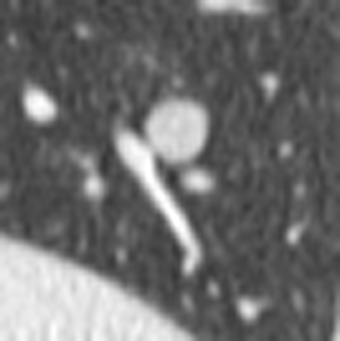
CT of the chest, targeted sagittal reformatted image, lung window.
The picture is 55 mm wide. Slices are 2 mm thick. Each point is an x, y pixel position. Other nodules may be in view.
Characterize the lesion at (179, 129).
Rounded solid nodule, about 12 by 11 mm. It is of uniform soft-tissue density and hides the vessels within it.